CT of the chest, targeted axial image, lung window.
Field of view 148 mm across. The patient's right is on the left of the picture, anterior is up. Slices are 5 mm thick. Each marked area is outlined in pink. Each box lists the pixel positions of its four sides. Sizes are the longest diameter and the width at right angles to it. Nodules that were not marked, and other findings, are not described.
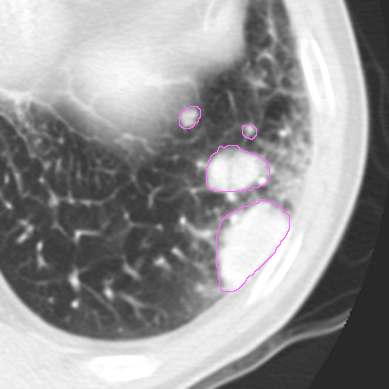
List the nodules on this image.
This slice shows four pulmonary lesions. (1) Nodule, 8 by 6 mm, within left=181, top=108, right=198, bottom=126. (2) 23 by 18 mm solid lesion, within left=208, top=147, right=267, bottom=189. (3) 38 by 22 mm solid lesion, within left=218, top=201, right=287, bottom=289. (4) Nodule, 5 mm, within left=244, top=127, right=254, bottom=137.